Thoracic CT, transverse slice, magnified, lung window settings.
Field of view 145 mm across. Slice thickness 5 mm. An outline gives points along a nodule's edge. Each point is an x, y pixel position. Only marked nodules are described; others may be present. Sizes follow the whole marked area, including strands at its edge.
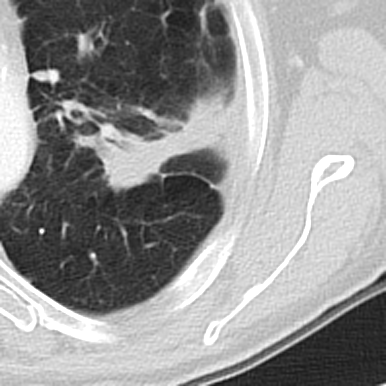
{"findings": "Solid mass in the lung, about 55 x 20 mm.", "appearance": "It is dense throughout, with no ground-glass part.", "position": "Its outline runs through (229, 108) (220, 103) (198, 107) (155, 144) (120, 146) (110, 150) (103, 159) (103, 177) (107, 187) (127, 190) (145, 186) (174, 159) (213, 147) (229, 131) (231, 125).", "impression": "Solid mass in the lung, 55 mm."}